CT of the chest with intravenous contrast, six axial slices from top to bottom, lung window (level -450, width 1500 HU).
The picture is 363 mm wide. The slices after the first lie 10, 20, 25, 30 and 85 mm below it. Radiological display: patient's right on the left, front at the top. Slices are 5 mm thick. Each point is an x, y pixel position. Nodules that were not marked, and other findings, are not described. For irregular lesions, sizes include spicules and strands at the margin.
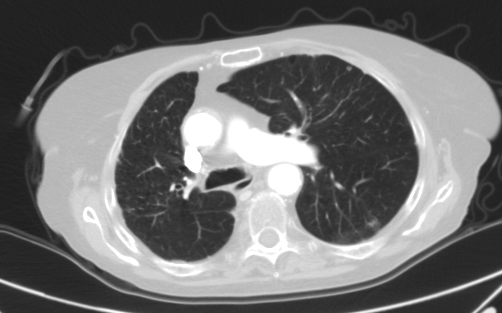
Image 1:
Nodule in the left upper lung, anteriorly, about 4 mm. It lies at (349, 68).
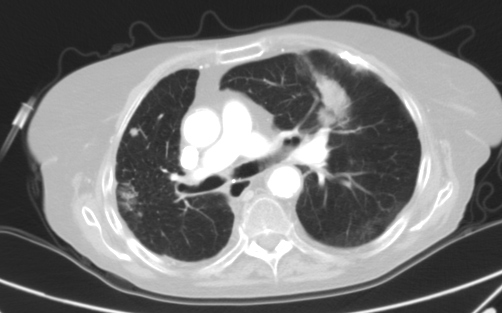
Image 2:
At least three lesions are seen on this slice. (1) 23 x 15 mm solid lesion in the right lung, posteriorly, at (129, 194). (2) Nodule, 6 mm, in the right lung, close to the pleura, at (133, 132). (3) Group of merging nodules or irregular mass, 41 x 29 mm, in the left lung, at (338, 107).
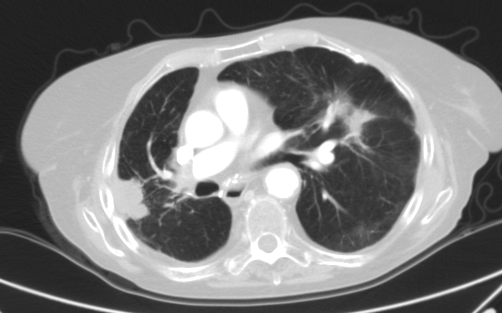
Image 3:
At least two lesions are seen on this slice. (1) 34 x 25 mm solid lesion in the right lung, posteriorly, at (130, 199). (2) 40 x 36 mm irregular mass or group of merging nodules in the left lung, at (353, 119).
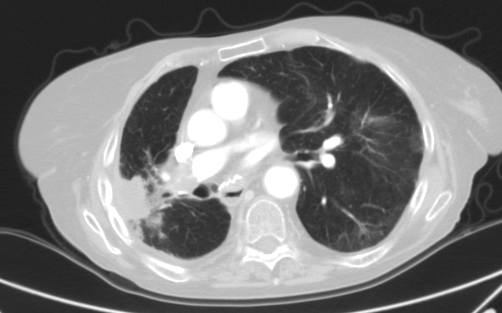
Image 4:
Irregular mass or group of merging nodules in the right lung, posteriorly, about 57 x 32 mm. Location on the image: (138, 203).
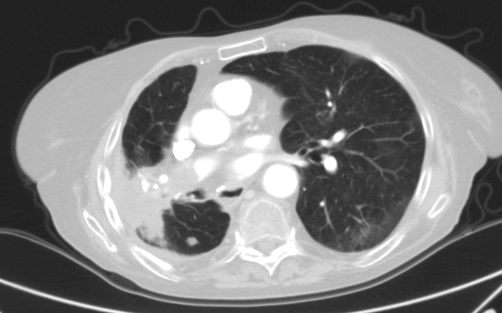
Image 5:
This slice shows at least two lesions. (1) 80 x 33 mm group of merging nodules or irregular mass in the right lung, posterior, at (142, 211). (2) Nodule, 6 mm, in the right lung, posteriorly, at (192, 241).
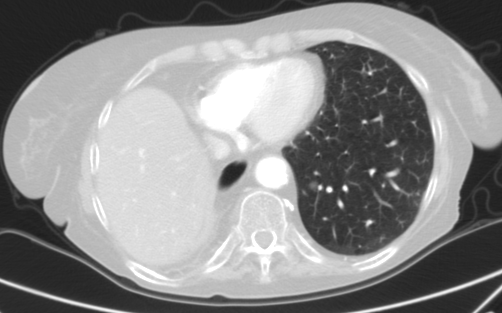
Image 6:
Ovoid lesion in the left lower lobe, peripheral, about 8 x 6 mm. Location on the image: (314, 184).
Conclusion: Multiple pulmonary lesions in both lungs.